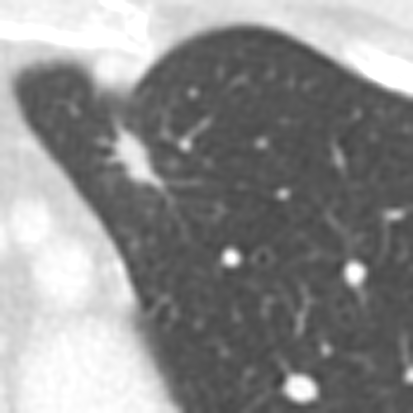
CT of the chest, targeted transverse slice, lung window.
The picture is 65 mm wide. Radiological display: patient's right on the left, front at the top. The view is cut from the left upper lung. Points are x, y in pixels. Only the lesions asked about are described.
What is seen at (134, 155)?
Lesion in the left upper zone, about 1.2 x 0.5 cm.